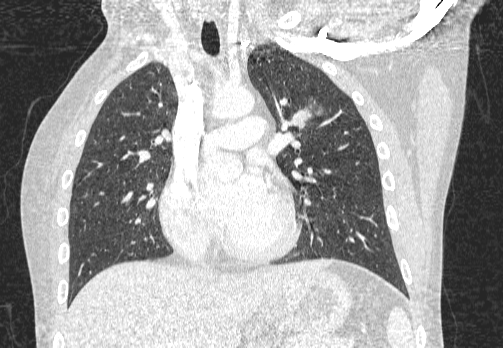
CT of the lungs, contrast-enhanced, coronal reconstruction, lung window.
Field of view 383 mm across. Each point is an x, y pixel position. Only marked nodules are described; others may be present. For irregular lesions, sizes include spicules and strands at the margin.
This plane shows an irregular solid pulmonary nodule of about 26 by 14 mm in the left lung. It lies at (299, 119).